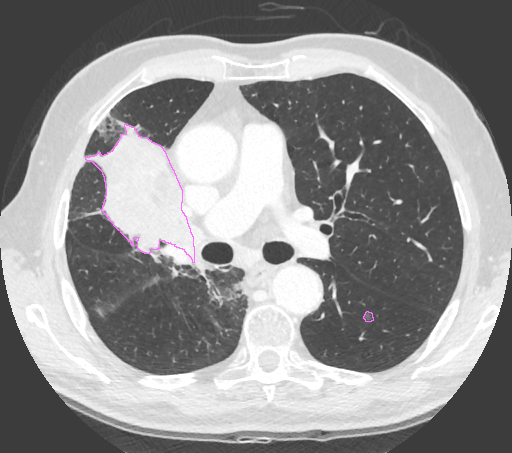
CT of the chest, contrast-enhanced, axial image at the level of the middle lung zones, lung window.
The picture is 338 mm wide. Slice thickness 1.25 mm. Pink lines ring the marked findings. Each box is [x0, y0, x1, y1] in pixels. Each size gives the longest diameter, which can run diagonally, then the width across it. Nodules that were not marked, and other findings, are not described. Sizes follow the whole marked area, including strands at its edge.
{"findings": "There are two pulmonary lesions on this slice. (1) Solid mass, 101 x 54 mm, in the right mid lung, against the mediastinum or hilum, within [86, 125, 193, 261]. (2) Nodule, 6 mm, in the left mid zone, posterior, away from the chest wall, within [364, 312, 372, 320].", "impression": "Multiple pulmonary lesions in both lungs, up to 101 mm here."}